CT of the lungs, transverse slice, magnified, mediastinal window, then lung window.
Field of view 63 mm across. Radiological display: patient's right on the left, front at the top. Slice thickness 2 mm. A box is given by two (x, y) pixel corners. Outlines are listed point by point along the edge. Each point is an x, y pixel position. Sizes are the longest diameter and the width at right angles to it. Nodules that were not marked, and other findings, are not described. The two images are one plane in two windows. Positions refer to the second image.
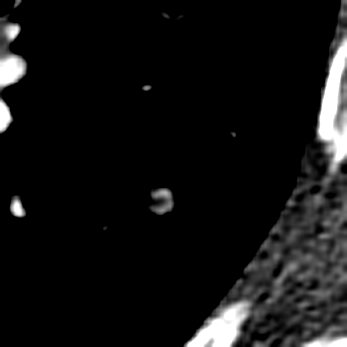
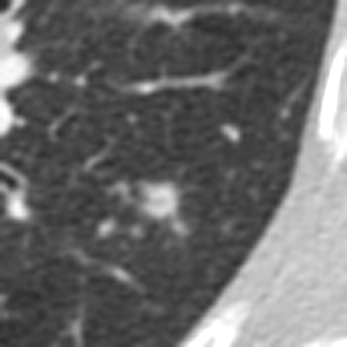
Two nodules are seen on this slice. (1) Nodule, 0.3 x 0.3 cm, away from the chest wall, within (129, 226)-(144, 241). (2) Solid nodule, 0.8 x 0.7 cm, outline (175, 186) (151, 186) (142, 216) (163, 224) (174, 217) (181, 204).